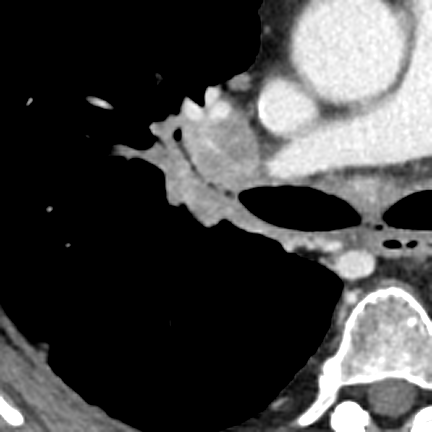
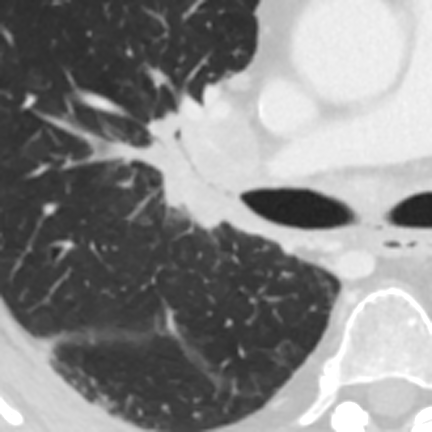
CT of the lungs, multiplanar views of a mass.
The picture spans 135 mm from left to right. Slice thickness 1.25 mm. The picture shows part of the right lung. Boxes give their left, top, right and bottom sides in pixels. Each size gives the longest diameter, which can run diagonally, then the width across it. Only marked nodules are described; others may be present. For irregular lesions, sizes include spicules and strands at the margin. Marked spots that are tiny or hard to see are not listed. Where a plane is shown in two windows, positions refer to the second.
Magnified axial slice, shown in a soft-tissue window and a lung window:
This slice shows an irregular solid mass of about 4.8 x 4.0 cm in the right lung. On the soft-tissue window it remains visible, about 80 HU. Position: left=143, top=89, right=270, bottom=232.
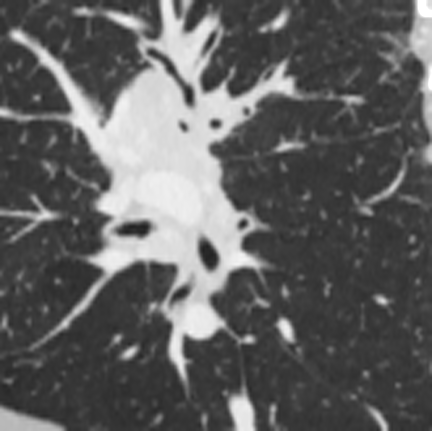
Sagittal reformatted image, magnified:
There is a solid mass in the right lung, measuring about 4.5 x 3.7 cm. Its bounding box is left=102, top=72, right=238, bottom=179.
Summary: Solid mass in the right lung. It measures 4.8 x 4.0 cm on its widest slice and 38 mm from top to bottom, volume about 19 mL.